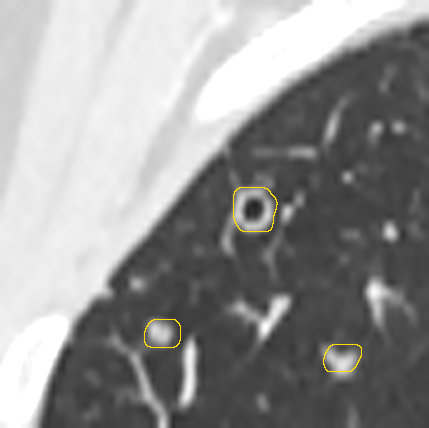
CT of the lungs, magnified sagittal reconstruction, lung window (level -550, width 1400 HU).
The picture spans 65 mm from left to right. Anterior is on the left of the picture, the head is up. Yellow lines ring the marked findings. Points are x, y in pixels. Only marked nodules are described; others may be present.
Description: Three nodules are seen on this plane. (1) Nodule, 5 mm, at (160, 333). (2) 8 mm nodule, at (254, 208). (3) 6 x 4 mm nodule, at (339, 357).
Summary: Multiple pulmonary nodules, up to 8 mm here.